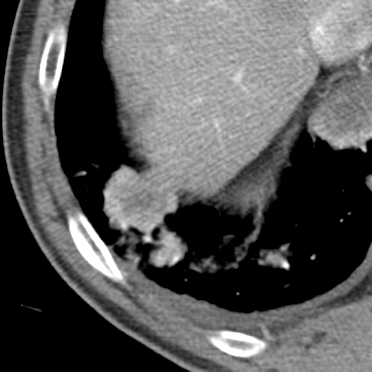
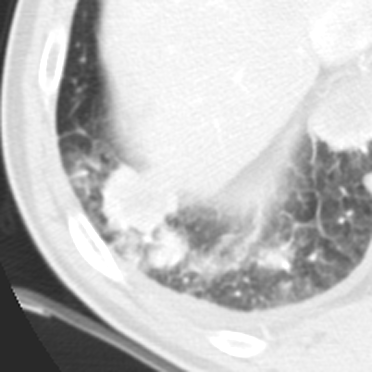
CT of the chest, targeted axial slice, shown in a soft-tissue window and a lung window.
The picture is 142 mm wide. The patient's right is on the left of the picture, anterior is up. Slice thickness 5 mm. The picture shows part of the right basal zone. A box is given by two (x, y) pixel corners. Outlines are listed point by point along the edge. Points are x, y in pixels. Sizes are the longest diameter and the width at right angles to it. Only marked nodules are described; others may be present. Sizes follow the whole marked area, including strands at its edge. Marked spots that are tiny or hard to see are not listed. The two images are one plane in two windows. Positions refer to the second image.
Findings: At least three lesions are seen on this slice. (1) 4.2 x 3.0 cm solid mass in the right basal lung, outline (124, 167) (104, 187) (107, 225) (138, 228) (118, 232) (113, 247) (141, 265) (147, 243) (149, 259) (167, 267) (186, 248) (181, 232) (158, 226) (175, 199) (152, 178). (2) 4.1 x 1.5 cm group of merging nodules or irregular mass in the basal zone of the right lung, outline (290, 248) (286, 242) (274, 242) (255, 263) (238, 263) (227, 255) (209, 254) (191, 248) (184, 262) (191, 273) (202, 278) (220, 277) (244, 263) (289, 273). (3) Nodule, 0.6 x 0.5 cm, in the right lung, within (278, 278)-(291, 291).
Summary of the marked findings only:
Multiple pulmonary lesions, up to 4.2 cm here.